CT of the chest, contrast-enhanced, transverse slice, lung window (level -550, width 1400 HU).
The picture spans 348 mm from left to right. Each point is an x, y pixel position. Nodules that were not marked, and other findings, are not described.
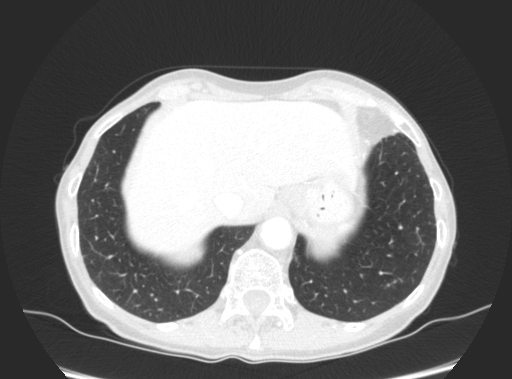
Findings: Nodule in the left basal lung, posteriorly, about 0.4 x 0.2 cm. Location on the image: (395, 282).
Conclusion: 0.4 cm nodule in the basal zone of the left lung.